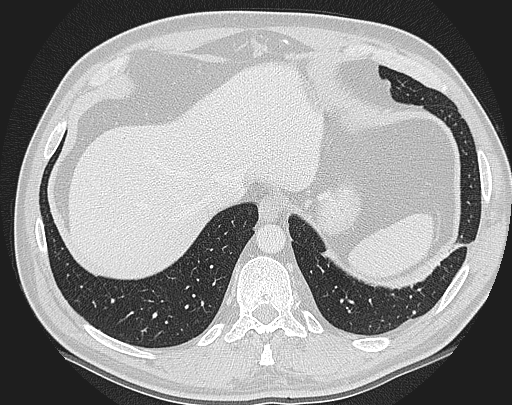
CT of the lungs, axial image, lung window.
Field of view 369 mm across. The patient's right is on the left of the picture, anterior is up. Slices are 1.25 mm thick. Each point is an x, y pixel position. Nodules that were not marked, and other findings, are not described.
- Findings: This slice shows a nodule of about 4 mm in the left lower zone, posterior.
- Position: (414, 312).
- Impression: Nodule in the lower zone of the left lung, 4 mm in average diameter.